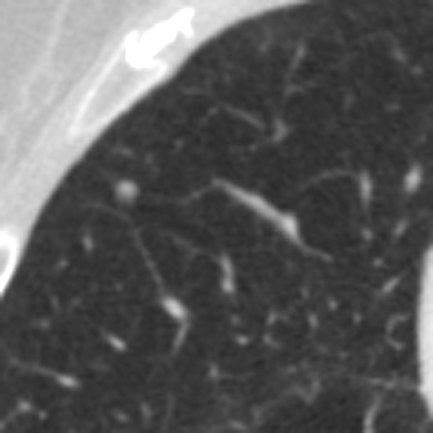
Chest CT, targeted axial image, lung window (level -450, width 1500 HU).
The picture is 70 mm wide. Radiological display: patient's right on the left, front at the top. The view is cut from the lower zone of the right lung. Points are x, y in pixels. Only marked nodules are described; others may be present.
- Findings: Lung nodule in the right lower zone, about 4 mm.
- Position: It lies at (128, 192).